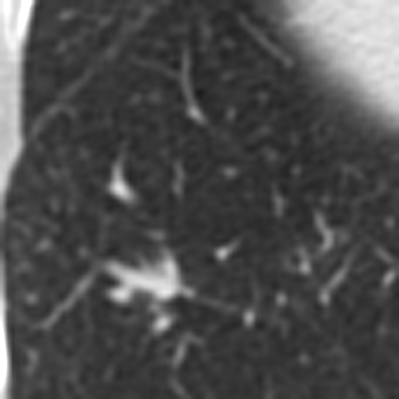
CT of the chest, five enlarged axial slices from top to bottom, lung window (level -450, width 1500 HU).
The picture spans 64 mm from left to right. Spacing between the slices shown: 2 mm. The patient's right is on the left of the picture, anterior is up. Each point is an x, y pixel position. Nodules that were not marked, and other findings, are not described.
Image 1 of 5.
Solid nodule in the lung, about 7 mm. It lies at (161, 281).
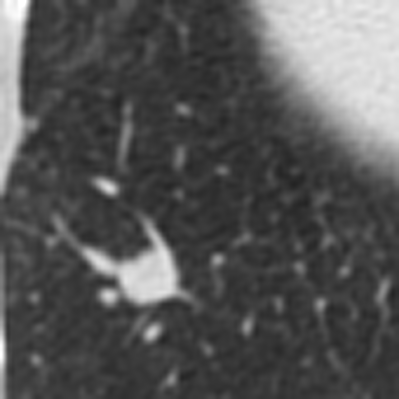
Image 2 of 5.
Solid nodule in the lung, away from the chest wall, about 11 x 10 mm. It is dense throughout, with no ground-glass part.
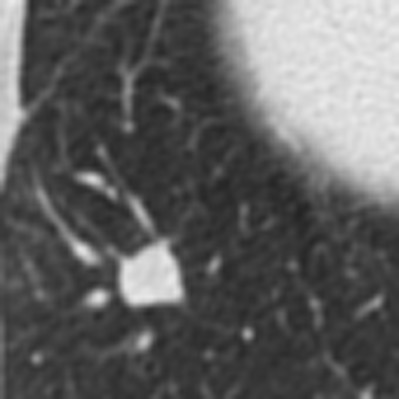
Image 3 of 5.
A solid nodule is seen in the lung, away from the chest wall; it measures about 12 x 12 mm on this slice.
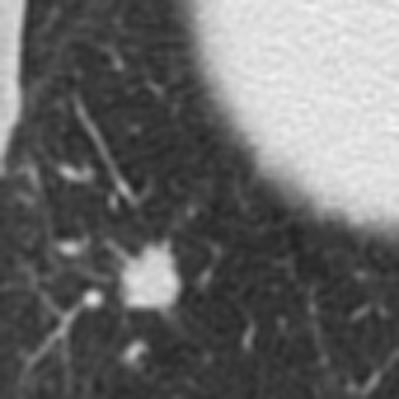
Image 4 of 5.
There is a solid nodule in the lung, away from the chest wall, measuring about 13 x 10 mm.
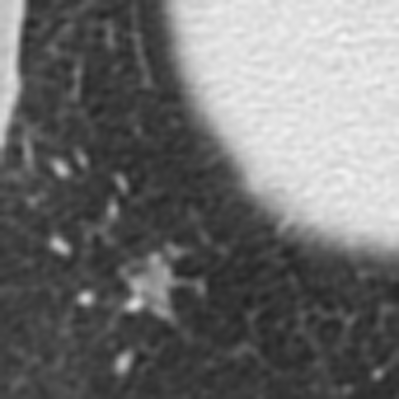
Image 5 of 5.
This slice shows a solid nodule of about 10 x 6 mm in the lung.
Conclusion: Solid nodule in the lung, up to 13 mm on these images.